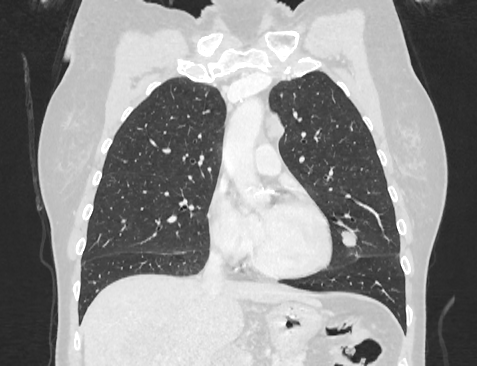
CT of the chest, coronal reformat, lung window (level -500, width 1500 HU).
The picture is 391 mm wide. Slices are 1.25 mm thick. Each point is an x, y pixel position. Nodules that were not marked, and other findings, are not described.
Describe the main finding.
A solid lung nodule is seen in the left lower lung; it measures about 15 x 10 mm on this plane.
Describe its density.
It is of uniform soft-tissue density and hides the vessels within it.
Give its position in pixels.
Position: (349, 239).